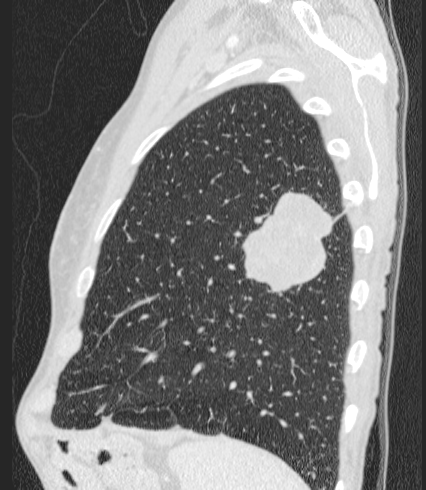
Thoracic CT, contrast-enhanced, sagittal reconstruction, lung window (level -500, width 1500 HU).
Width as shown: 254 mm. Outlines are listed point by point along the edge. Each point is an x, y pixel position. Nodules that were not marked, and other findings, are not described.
This plane shows a solid mass of about 62 x 50 mm in the mid zone. Its outline runs through 309,195 283,193 272,214 242,244 248,276 268,284 272,291 310,281 325,267 321,237 330,234 332,218.